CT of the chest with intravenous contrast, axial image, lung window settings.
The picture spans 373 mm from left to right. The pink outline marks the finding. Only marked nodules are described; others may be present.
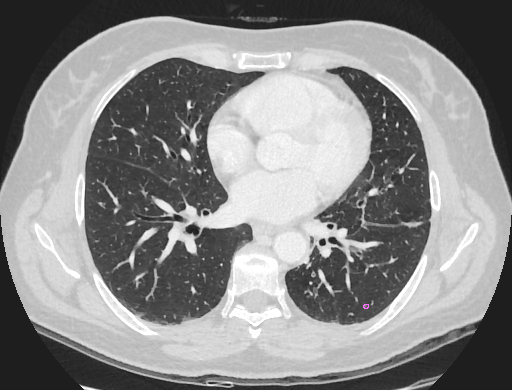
Lung nodule in the left lung, posterior, about 3 mm.